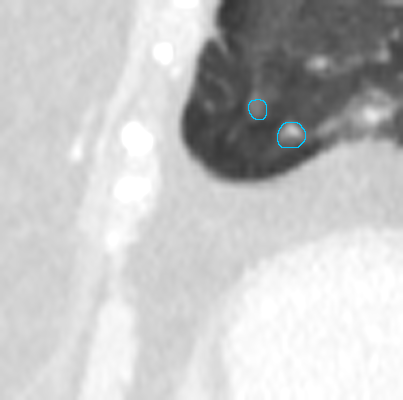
Thoracic CT, enlarged sagittal reformat, lung window.
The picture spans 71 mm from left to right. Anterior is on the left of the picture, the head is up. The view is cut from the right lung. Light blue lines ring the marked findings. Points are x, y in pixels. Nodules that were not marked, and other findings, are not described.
Description: This plane shows two pulmonary nodules. (1) Lung nodule, 3 mm, in the right lung, at (257, 108). (2) Lung nodule, 5 mm, in the right lung, at (291, 134).
Summary: Multiple pulmonary nodules, up to 5 mm here.